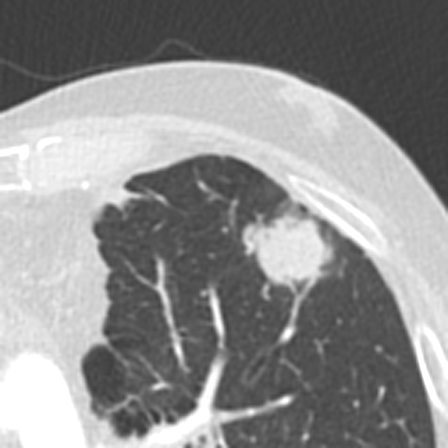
Chest CT, six magnified axial slices from top to bottom, lung window (level -600, width 1600 HU).
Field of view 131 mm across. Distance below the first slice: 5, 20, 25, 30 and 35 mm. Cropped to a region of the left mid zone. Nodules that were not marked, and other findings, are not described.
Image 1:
A solid mass is seen in the left mid lung; it measures about 2.1 x 2.0 cm on this slice. It is larger on the slices below.
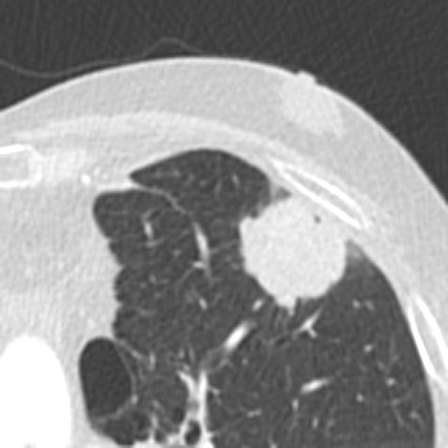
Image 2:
There is a solid mass in the left mid lung, measuring about 3.1 x 2.7 cm.
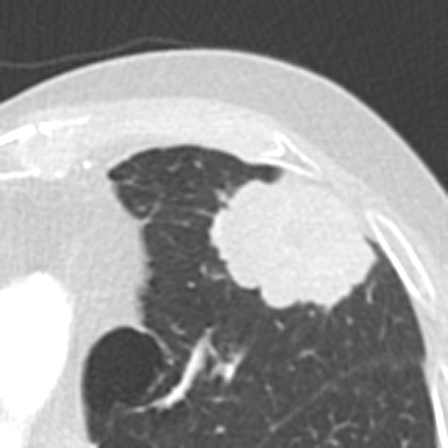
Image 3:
Solid mass in the left mid lung, abutting the pleura, about 4.6 x 3.8 cm. It is of uniform soft-tissue density and hides the vessels within it.
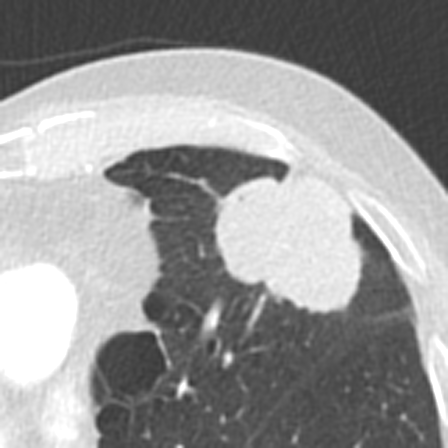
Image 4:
A solid mass is seen in the left mid zone, in contact with the chest wall pleura; it measures about 4.6 x 3.7 cm on this slice.
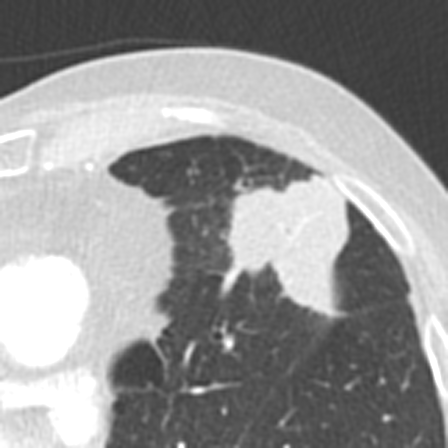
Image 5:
A solid mass is seen in the left mid lung; it measures about 4.2 x 3.7 cm on this slice.
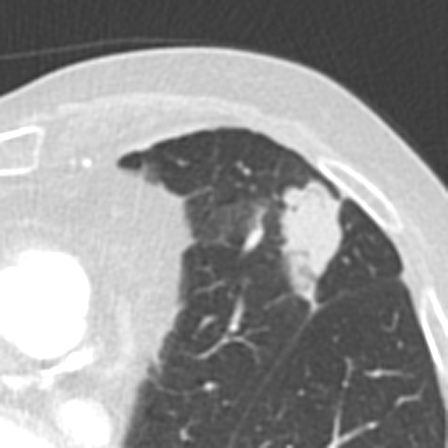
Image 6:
Solid mass in the left mid lung, about 2.4 x 1.7 cm. This slice passes near its lower edge.
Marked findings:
Solid mass in the mid zone of the left lung. It has a volume of about 34 mL and a craniocaudal extent of 41 mm.